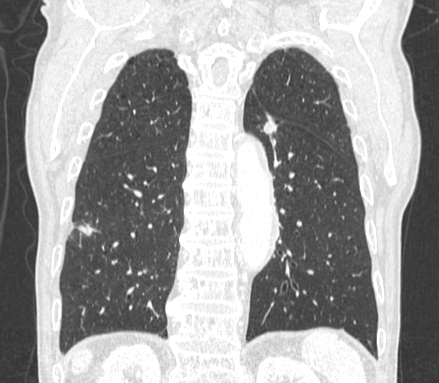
CT of the chest, contrast-enhanced, coronal reformat, lung window.
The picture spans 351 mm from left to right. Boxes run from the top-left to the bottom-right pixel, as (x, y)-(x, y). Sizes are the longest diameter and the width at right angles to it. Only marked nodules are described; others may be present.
On this image: Two nodules are seen on this plane. (1) 18 x 9 mm solid nodule in the right lung, within (73, 224)-(95, 234). (2) Solid nodule, 14 x 11 mm, in the left upper lung, within (262, 120)-(277, 135).
Impression: Multiple pulmonary nodules in both lungs, up to 18 mm here.